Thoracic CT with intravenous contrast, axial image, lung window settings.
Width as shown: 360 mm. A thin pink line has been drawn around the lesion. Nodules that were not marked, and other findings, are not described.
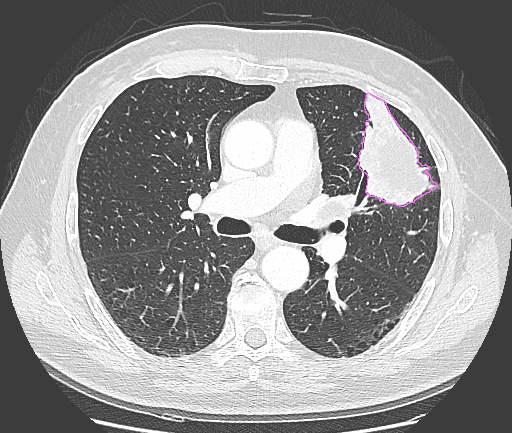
FINDINGS: A solid mass is seen in the left mid lung, anterior; it measures about 82 by 48 mm on this slice.
Conclusion: Solid mass in the mid zone of the left lung, 82 mm.